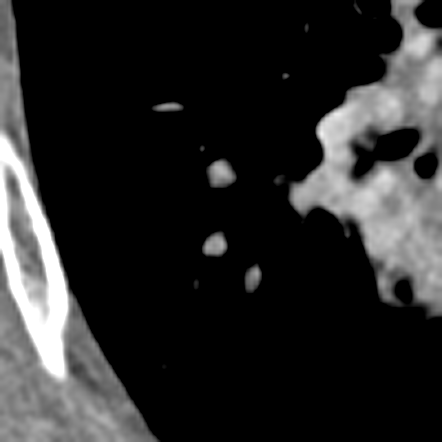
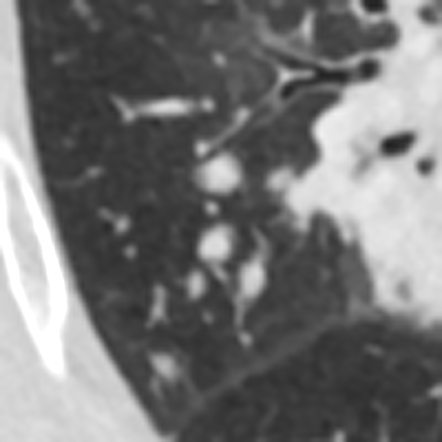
Thoracic CT, one nodule in several planes.
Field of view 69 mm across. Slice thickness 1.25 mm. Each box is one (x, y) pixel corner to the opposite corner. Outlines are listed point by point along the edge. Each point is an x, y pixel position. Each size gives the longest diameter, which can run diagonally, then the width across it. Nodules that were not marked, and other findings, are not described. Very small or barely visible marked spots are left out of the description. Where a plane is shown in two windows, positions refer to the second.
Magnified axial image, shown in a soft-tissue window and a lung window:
This slice shows at least two nodules. (1) Solid nodule, 7 by 5 mm, surrounded by aerated lung, outline 233,223 204,240 205,259 233,261 238,247. (2) Nodule, 5 mm, away from the chest wall, outline 236,275 239,289 254,299 260,292 259,271.
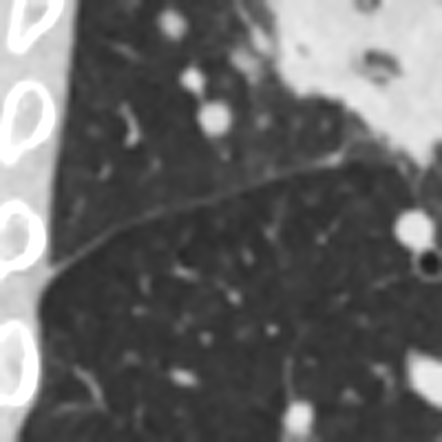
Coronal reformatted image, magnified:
A solid nodule is seen in the lung; it measures about 6 mm on this plane. Its edge follows 206,103 199,116 202,129 228,132 233,117 227,104.
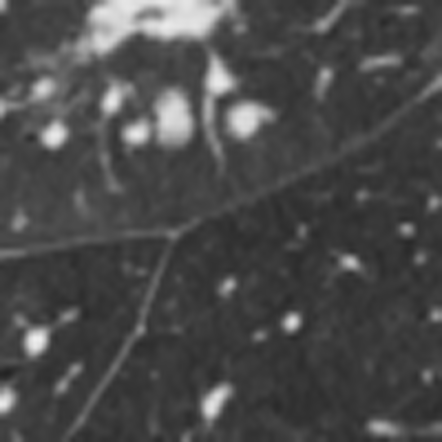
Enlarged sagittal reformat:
There is a solid nodule in the lung, measuring about 6 mm. Location on the image: (231, 102) to (266, 134).
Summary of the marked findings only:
These slices show multiple nodules.